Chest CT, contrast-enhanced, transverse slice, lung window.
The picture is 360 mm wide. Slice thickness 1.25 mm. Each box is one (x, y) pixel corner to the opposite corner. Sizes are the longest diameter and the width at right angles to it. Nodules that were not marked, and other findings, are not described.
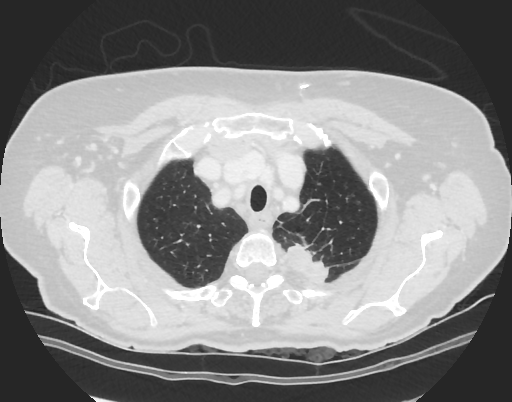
{"findings": "There is a solid lung mass in the left upper zone, posterior, measuring about 34 x 17 mm. It is larger on the slices below.", "position": "(287, 244) to (328, 283)."}